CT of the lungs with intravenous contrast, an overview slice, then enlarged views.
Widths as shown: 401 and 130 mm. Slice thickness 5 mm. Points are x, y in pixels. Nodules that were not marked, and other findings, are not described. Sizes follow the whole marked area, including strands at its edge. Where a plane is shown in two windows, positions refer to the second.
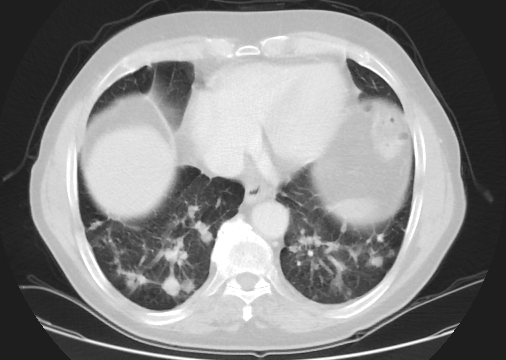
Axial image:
This slice shows at least seven lesions. (1) 2.3 x 1.4 cm cluster of touching nodules or irregular nodule in the right basal lung, posterior, at (131, 277). (2) Irregular mass or group of merging nodules, 4.8 x 2.9 cm, in the right basal lung, posteriorly, at (171, 285). (3) Solid nodule, 2.1 x 1.1 cm, in the right basal zone, posterior, at (205, 235). (4) 4.0 x 1.4 cm irregular mass or group of merging nodules in the basal zone of the left lung, posteriorly, at (315, 240). (5) Solid lesion, 1.6 x 0.9 cm, in the left basal lung, posterior, at (338, 282). (6) 0.5 x 0.4 cm nodule in the left basal zone, posteriorly, surrounded by aerated lung, at (373, 253). (7) Irregular nodule or cluster of touching nodules, 2.3 x 1.0 cm, in the basal zone of the left lung, posterior, at (377, 261).
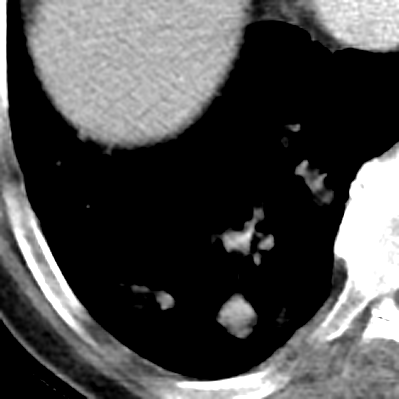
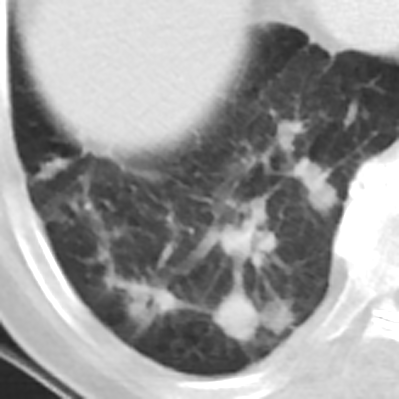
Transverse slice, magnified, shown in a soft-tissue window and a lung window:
At least three lesions are seen on this slice. (1) 2.3 x 1.4 cm irregular nodule or cluster of touching nodules, at (141, 297). (2) 4.8 x 2.9 cm group of merging nodules or irregular mass, at (236, 313). (3) Solid nodule, 2.1 x 1.1 cm, at (323, 197).
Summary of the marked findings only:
Multiple pulmonary lesions in both lungs.